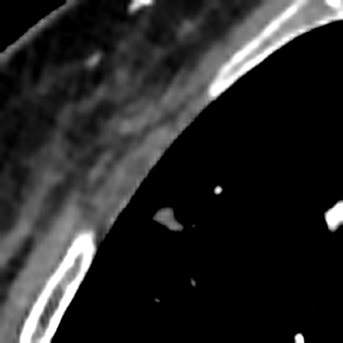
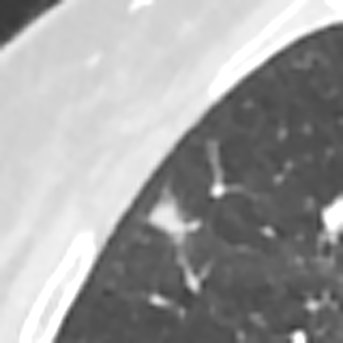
CT of the lungs, targeted axial slice, shown in a soft-tissue window and a lung window.
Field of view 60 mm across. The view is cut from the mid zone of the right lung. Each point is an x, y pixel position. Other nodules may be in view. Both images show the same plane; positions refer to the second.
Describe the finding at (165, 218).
Solid pulmonary nodule in the right mid zone, subpleural, about 11 x 9 mm.